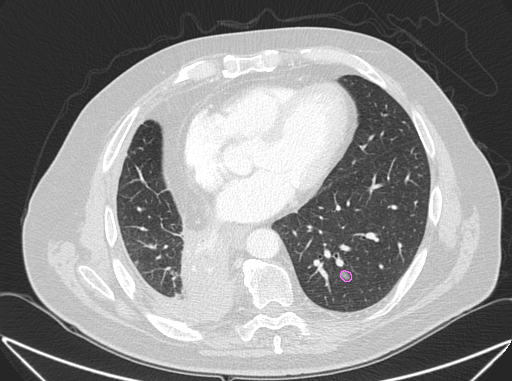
Chest CT, axial image, lung window (level -500, width 1500 HU).
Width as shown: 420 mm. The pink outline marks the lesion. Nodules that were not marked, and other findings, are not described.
On this image: This slice shows a solid nodule of about 9 by 7 mm in the left lower lobe, posteriorly.